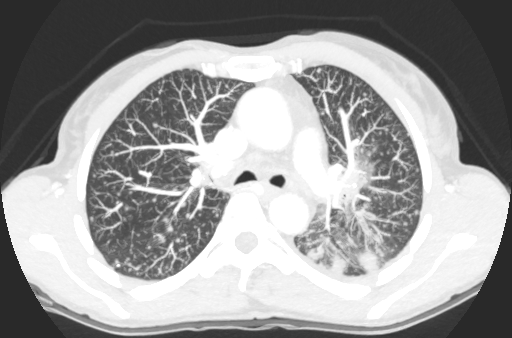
CT of the chest, contrast-enhanced, 9 mm axial MIP, lung window (level -550, width 1400 HU).
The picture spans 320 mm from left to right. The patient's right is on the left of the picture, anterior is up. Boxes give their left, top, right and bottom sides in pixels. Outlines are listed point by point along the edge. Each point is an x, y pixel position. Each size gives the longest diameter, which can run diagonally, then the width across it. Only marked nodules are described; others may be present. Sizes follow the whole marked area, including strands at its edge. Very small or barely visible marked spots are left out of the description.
Description: This projection shows at least five nodules. (1) 5 mm pulmonary nodule in the right lung, posteriorly, within left=166, top=225, right=173, bottom=232. (2) 4 mm pulmonary nodule in the right lung, at (188, 215). (3) 13 x 10 mm lesion in the left lung, posteriorly, outline (321, 244) (319, 244) (316, 249) (310, 249) (307, 257) (315, 262) (322, 260) (321, 259) (324, 256) (323, 255) (325, 253) (325, 249). (4) Irregular nodule or cluster of touching nodules, 19 x 12 mm, in the left lung, posteriorly, outline (319, 264) (336, 273) (347, 273) (344, 271) (348, 267) (348, 262) (341, 258) (338, 254) (332, 255) (330, 259) (330, 267) (328, 269) (324, 264). (5) Lesion, 17 x 15 mm, in the left lung, posterior, within left=357, top=246, right=380, bottom=273.
Conclusion: Multiple pulmonary nodules in both lungs, up to 19 mm here.